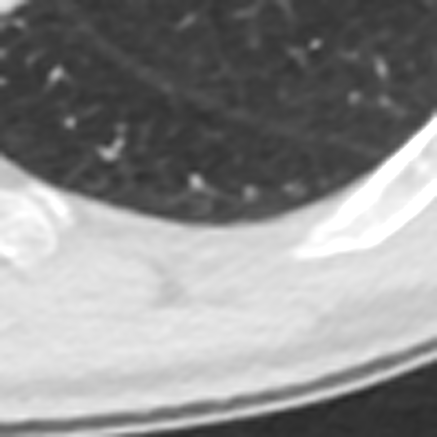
CT of the lungs, three magnified axial slices from top to bottom, lung window (level -500, width 1500 HU).
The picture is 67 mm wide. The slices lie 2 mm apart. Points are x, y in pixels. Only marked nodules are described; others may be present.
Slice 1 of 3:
There is a nodule in the lung, measuring about 0.4 x 0.2 cm. It is larger on the slices below. It lies at (290, 191).
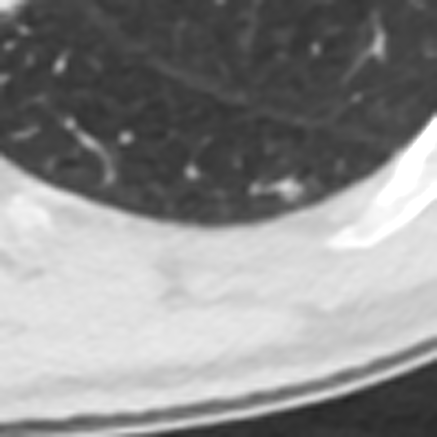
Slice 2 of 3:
Nodule in the lung, about 0.5 x 0.5 cm. Location on the image: (292, 190).
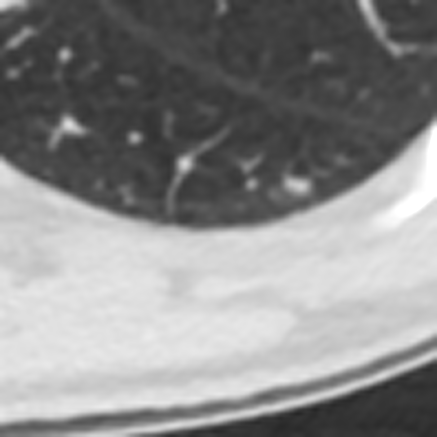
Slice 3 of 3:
A nodule is seen in the lung; it measures about 0.5 x 0.3 cm on this slice. It lies at (297, 189).
IMPRESSION: Nodule in the lung, up to 0.5 cm on these images.